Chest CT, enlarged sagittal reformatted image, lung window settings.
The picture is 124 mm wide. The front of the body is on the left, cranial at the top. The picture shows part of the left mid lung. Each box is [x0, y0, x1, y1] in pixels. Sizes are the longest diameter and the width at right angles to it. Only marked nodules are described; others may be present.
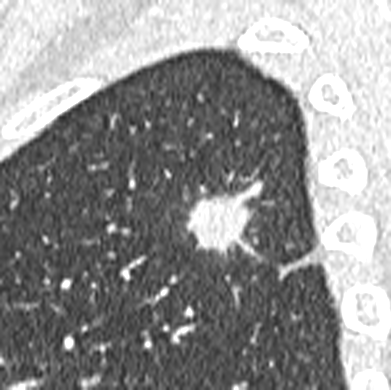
There is a solid nodule in the mid zone of the left lung, measuring about 28 x 18 mm. It is dense throughout, with no ground-glass part. Position: [190, 181, 263, 251].